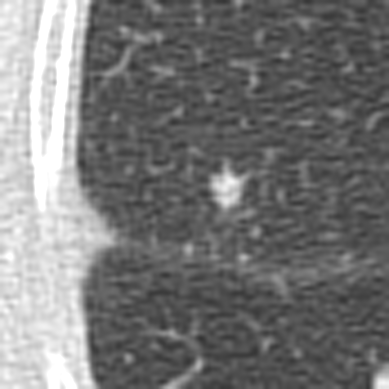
Chest CT, axial image, magnified, lung window.
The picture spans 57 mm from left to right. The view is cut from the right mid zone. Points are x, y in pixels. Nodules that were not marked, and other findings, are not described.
On this image: This slice shows a solid nodule of about 6 mm in the right mid zone, surrounded by aerated lung. It lies at (228, 192).